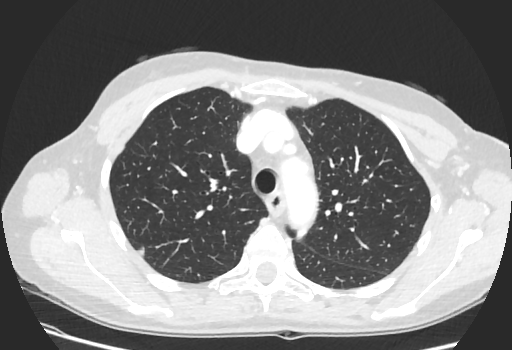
CT of the chest, contrast-enhanced, an overview slice, then enlarged views.
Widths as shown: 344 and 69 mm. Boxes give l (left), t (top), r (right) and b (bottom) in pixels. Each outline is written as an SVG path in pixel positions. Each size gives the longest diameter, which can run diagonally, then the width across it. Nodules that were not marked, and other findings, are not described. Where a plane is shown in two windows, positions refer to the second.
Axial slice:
There is a nodule in the right upper lung, posterior, in contact with the chest wall pleura, measuring about 0.5 x 0.4 cm. Location on the image: l=138, t=250, r=144, b=256.
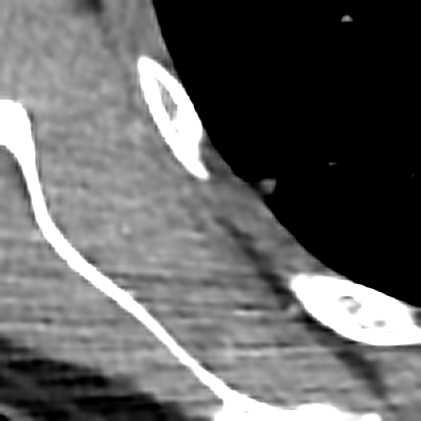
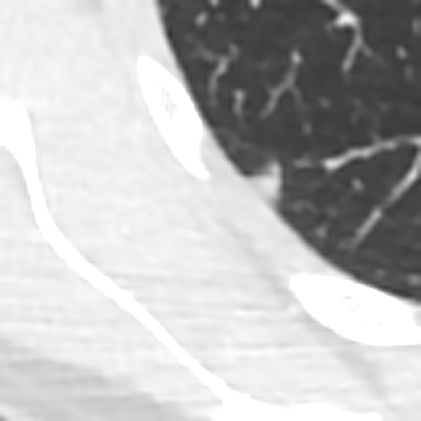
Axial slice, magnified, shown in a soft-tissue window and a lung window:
Nodule in the lung, against the costal pleura, about 0.5 x 0.4 cm. Its outline runs through M254 181L275 203L281 201L279 176Z.
Conclusion: Nodule in the right upper zone, up to 0.5 cm on these images.